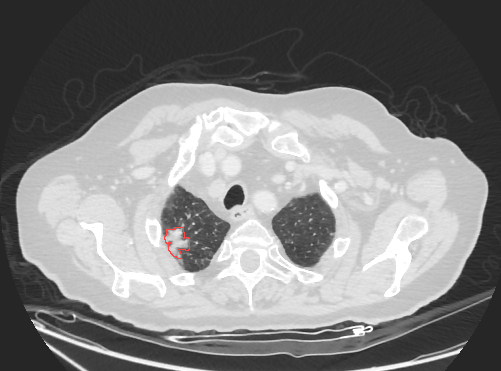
Thoracic CT, transverse slice, lung window settings.
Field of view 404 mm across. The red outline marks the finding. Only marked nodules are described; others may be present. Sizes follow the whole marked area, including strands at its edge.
Description: An irregularly shaped solid lung nodule is seen in the right apical zone, subpleural; it measures about 25 by 18 mm on this slice.